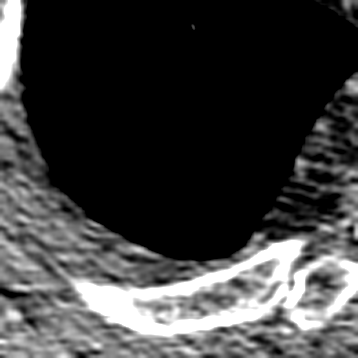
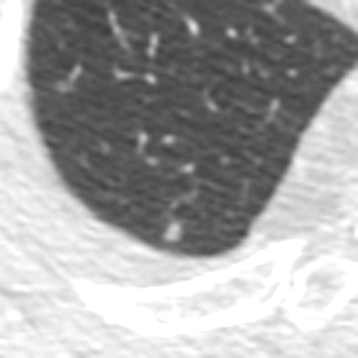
Chest CT, enlarged axial slice, mediastinal window, then lung window.
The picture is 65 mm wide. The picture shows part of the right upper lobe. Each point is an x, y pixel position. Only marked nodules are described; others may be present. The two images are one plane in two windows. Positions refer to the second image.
- Findings: A lung nodule is seen in the right upper lobe; it measures about 0.4 x 0.3 cm on this slice.
- Position: (174, 229).
- Impression: 0.4 cm lung nodule in the right upper lobe.